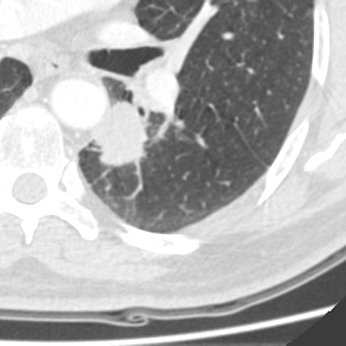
CT of the chest, axial slice, magnified, lung window.
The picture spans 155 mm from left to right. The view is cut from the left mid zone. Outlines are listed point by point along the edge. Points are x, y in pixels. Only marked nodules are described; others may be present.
Findings: Solid mass in the left mid zone, abutting the mediastinal or hilar structures, about 28 x 25 mm. It is dense throughout, with no ground-glass part. Its edge follows 126,103 119,103 113,107 96,126 92,135 103,148 102,160 127,162 142,157 144,136 140,127 139,114 136,108.